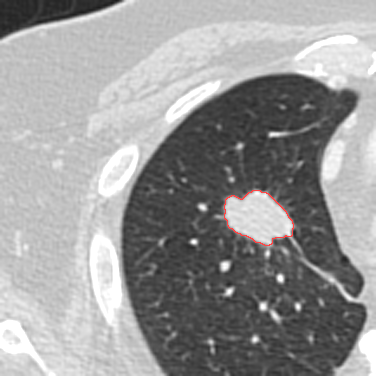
CT of the chest, axial slice, magnified, lung window (level -500, width 1500 HU).
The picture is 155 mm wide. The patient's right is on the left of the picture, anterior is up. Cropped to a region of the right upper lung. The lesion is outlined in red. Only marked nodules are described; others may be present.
Findings: A solid lung mass is seen in the right upper zone, surrounded by aerated lung; it measures about 30 by 19 mm on this slice. It is dense throughout, with no ground-glass part.